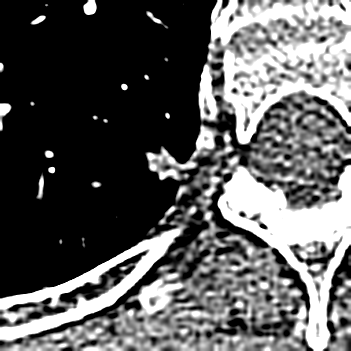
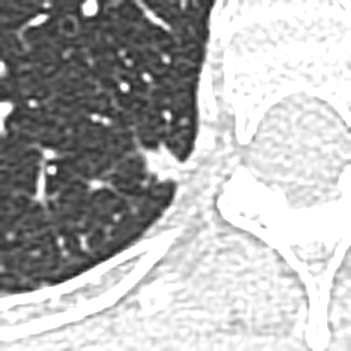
Chest CT, several views of one nodule.
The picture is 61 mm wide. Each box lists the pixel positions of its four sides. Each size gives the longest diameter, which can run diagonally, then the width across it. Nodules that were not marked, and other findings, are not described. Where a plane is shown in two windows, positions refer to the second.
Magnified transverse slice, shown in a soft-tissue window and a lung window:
Solid nodule in the lung, about 8 by 6 mm. Location on the image: left=148, top=144, right=184, bottom=184.
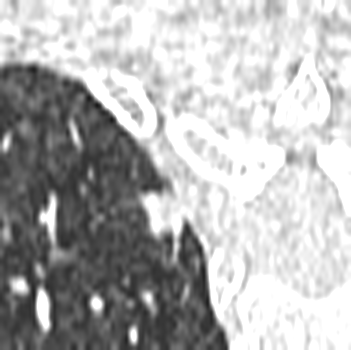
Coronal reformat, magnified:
Solid nodule in the lung, about 9 by 7 mm. Position: left=142, top=193, right=185, bottom=228.
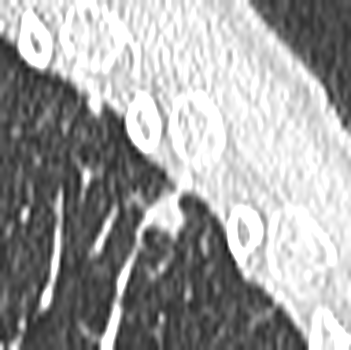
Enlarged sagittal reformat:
A solid nodule is seen in the lung; it measures about 8 mm on this plane. Position: left=145, top=193, right=187, bottom=228.
Impression: Solid nodule in the lung. It has a volume of about 190 mm³ and a craniocaudal extent of 6 mm.